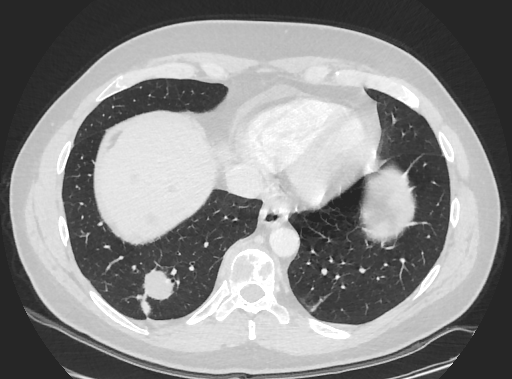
Chest CT with intravenous contrast, four axial slices from top to bottom, lung window settings.
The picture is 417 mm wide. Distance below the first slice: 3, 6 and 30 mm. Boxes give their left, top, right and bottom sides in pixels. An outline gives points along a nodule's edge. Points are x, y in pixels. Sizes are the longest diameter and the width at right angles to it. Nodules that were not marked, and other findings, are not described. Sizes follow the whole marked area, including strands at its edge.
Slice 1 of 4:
This slice shows a solid mass of about 38 by 25 mm in the right lower lobe, posterior. It lies within left=141, top=271, right=174, bottom=315.
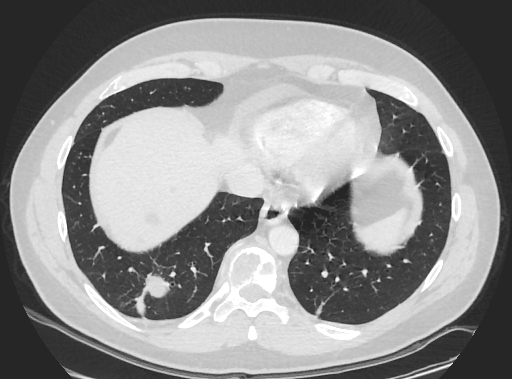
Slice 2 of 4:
It measures about 38 by 21 mm on this slice. Its outline runs through (164, 276) (150, 275) (146, 278) (143, 291) (134, 302) (136, 302) (140, 315) (144, 310) (143, 297) (147, 293) (152, 293) (156, 297) (164, 296) (167, 293) (167, 287) (163, 284).
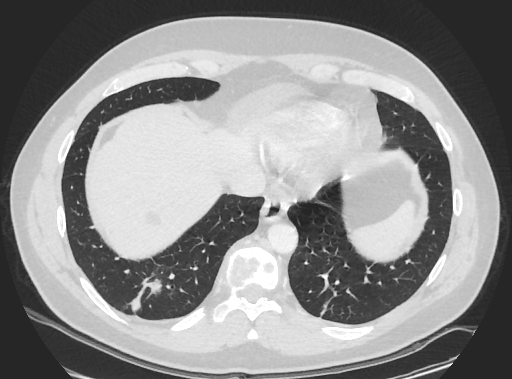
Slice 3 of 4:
The mass measures about 33 by 13 mm here. Outline: (156, 280) (143, 285) (142, 289) (133, 300) (134, 313) (138, 310) (140, 305) (140, 300) (145, 291) (148, 289) (151, 292) (154, 292) (159, 288) (159, 283).
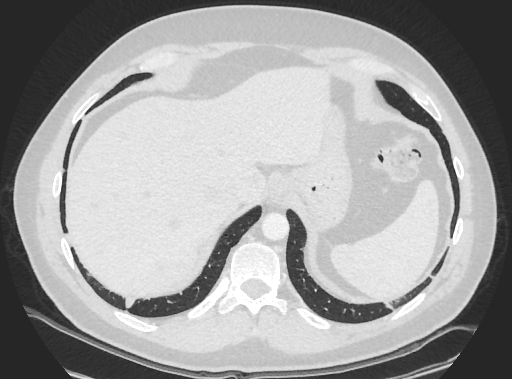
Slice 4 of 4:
No nodule is recorded at this level.
Impression: Solid mass in the right lower lobe, up to 38 mm on these images.